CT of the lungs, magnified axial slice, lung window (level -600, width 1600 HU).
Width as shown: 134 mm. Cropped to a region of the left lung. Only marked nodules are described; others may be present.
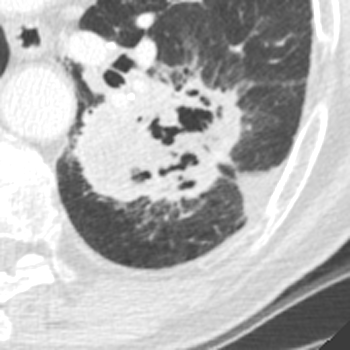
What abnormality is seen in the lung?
Cavitating mass in the left lung, about 69 x 56 mm.
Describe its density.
There is cavitation within it.